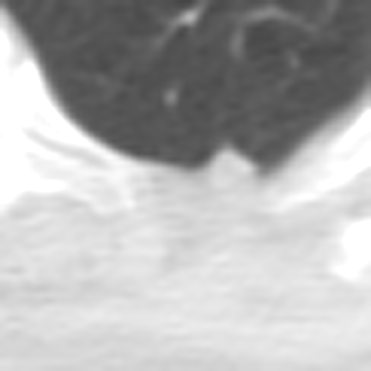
Thoracic CT, enlarged axial slice, lung window settings.
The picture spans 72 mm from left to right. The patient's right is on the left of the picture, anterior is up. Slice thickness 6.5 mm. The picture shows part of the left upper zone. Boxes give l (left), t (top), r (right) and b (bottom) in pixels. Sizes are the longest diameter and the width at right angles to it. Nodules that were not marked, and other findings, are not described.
An ovoid nodule is seen in the left upper zone, abutting the pleura; it measures about 10 x 7 mm on this slice. Position: l=207, t=146, r=258, b=181.